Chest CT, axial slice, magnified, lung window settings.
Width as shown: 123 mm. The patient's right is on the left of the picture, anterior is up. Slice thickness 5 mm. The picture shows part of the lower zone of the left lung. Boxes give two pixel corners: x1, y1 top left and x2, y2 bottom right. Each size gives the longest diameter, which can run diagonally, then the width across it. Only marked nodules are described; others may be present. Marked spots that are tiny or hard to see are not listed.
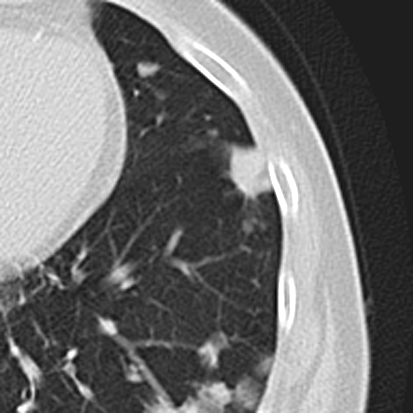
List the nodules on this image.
At least three nodules are seen on this slice. (1) Lung nodule, 7 mm, in the left lung, subpleural, within x1=140 y1=58 x2=160 y2=76. (2) 12 x 8 mm lung nodule in the left lung, within x1=202 y1=329 x2=231 y2=367. (3) Solid lung nodule, 18 x 12 mm, in the left lower zone, within x1=228 y1=146 x2=270 y2=201.